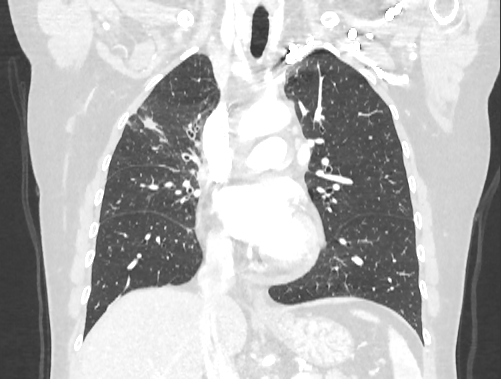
CT of the lungs, coronal reformatted image, lung window.
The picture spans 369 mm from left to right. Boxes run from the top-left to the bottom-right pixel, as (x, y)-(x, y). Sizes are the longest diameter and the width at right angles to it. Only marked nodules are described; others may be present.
FINDINGS: There is a solid lesion in the right upper lobe, measuring about 1.1 x 0.7 cm. Its bounding box is (145, 117)-(156, 128).
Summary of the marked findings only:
1.1 cm solid lesion in the right upper lobe.